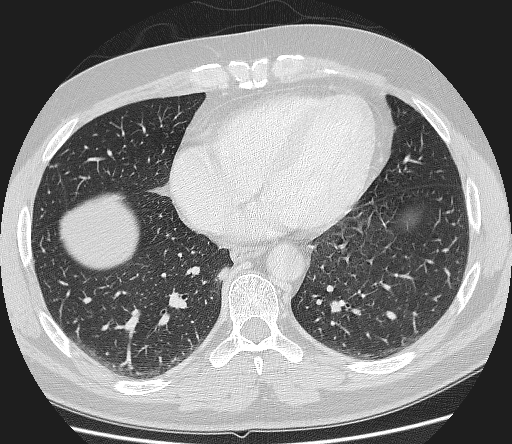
CT of the chest, contrast-enhanced, series of five axial images, cranial to caudal, lung window (level -450, width 1500 HU).
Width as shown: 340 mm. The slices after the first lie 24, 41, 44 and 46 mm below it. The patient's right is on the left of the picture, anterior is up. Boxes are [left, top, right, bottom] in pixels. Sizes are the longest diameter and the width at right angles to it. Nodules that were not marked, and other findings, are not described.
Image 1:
This slice shows a solid lung nodule of about 12 by 6 mm in the right lower lobe. It is larger on the slices above. Location on the image: [217, 267, 229, 280].
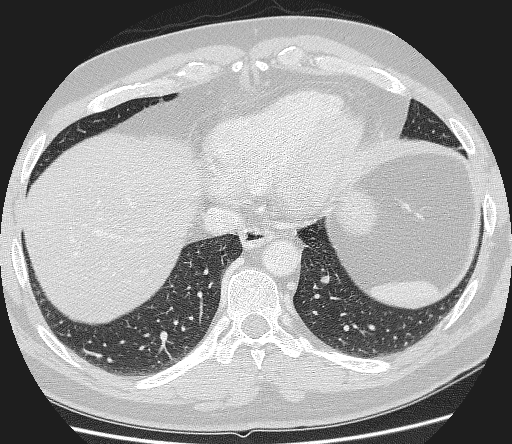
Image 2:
This slice shows a solid lung nodule of about 6 mm in the left lower lobe. Position: [321, 276, 329, 283].
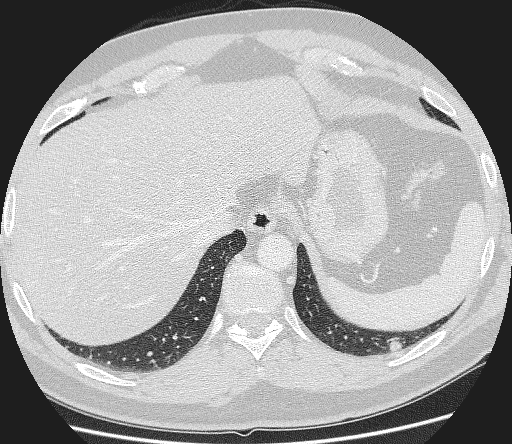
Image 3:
This slice shows a solid lung nodule of about 9 mm in the left lower lobe, posterior, against the costal pleura. It is dense throughout, with no ground-glass part. Its bounding box is [391, 342, 403, 352].
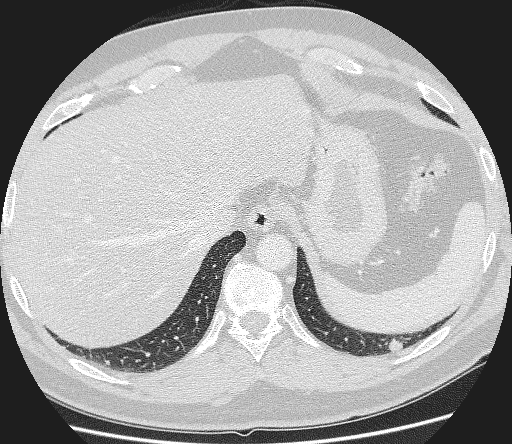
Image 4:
Solid lung nodule in the left lower lobe, posteriorly, against the costal pleura, about 10 by 10 mm. It lies within [390, 338, 403, 351].
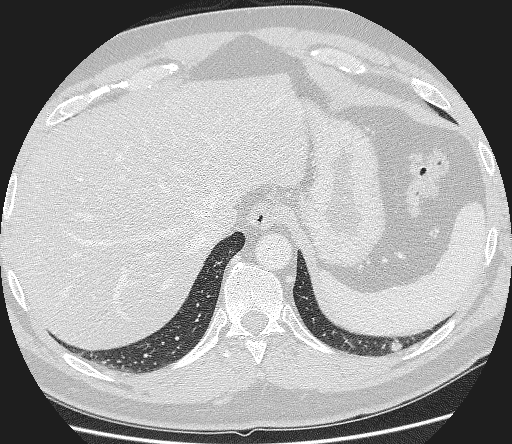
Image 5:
This slice shows a solid lung nodule of about 9 mm in the left lower lobe, posterior, abutting the pleura. It lies within [391, 342, 403, 351].
Impression: Three nodules are seen on these slices in both lungs.